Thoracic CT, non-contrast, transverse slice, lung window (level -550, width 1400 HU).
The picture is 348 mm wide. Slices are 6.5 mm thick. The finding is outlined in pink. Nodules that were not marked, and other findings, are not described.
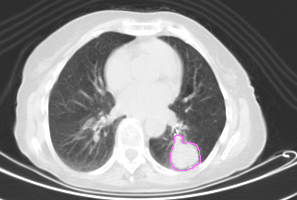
{"findings": "A solid mass is seen in the left lung, posteriorly; it measures about 41 x 34 mm on this slice.", "appearance": "It is dense throughout, with no ground-glass part.", "impression": "Left lung: solid mass, 41 mm. A lung mass over 3 cm is treated as cancer until proven otherwise and usually needs PET/CT and tissue sampling."}